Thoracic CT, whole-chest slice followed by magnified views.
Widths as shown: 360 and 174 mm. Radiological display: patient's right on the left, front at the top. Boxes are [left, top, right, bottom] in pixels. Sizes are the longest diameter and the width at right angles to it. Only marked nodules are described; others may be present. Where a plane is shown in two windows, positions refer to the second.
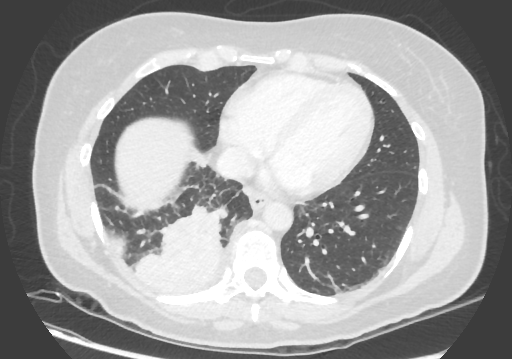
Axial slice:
A solid mass is seen in the right lung, posterior; it measures about 82 by 53 mm on this slice. Its bounding box is [128, 204, 227, 295].
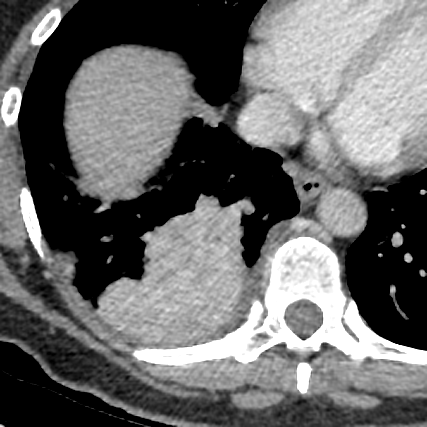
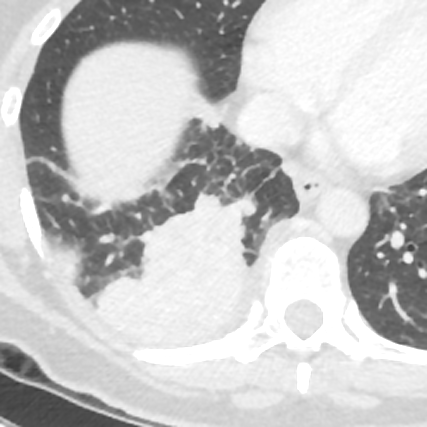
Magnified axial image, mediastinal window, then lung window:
There is a solid mass in the lung, measuring about 82 by 53 mm. It is of soft-tissue attenuation, about 90 HU. It lies within [85, 191, 256, 349].
Conclusion: Solid mass in the right lung, up to 82 mm on these images.